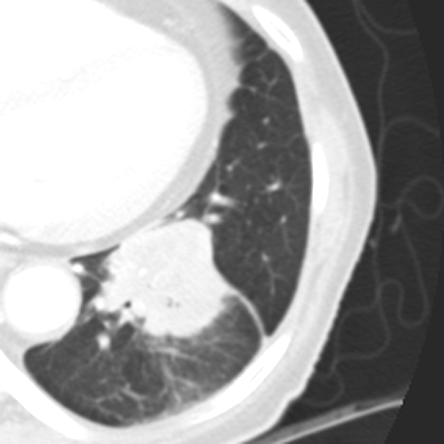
Chest CT, magnified axial image, lung window.
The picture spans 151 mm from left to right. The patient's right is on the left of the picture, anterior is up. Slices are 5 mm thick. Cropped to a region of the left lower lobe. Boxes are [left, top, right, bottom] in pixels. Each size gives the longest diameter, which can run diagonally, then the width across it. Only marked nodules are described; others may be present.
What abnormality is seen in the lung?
There is a solid mass in the left lower lobe, measuring about 4.5 x 4.0 cm.
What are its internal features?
It is dense throughout, with no ground-glass part.
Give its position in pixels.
Position: [103, 220, 233, 336].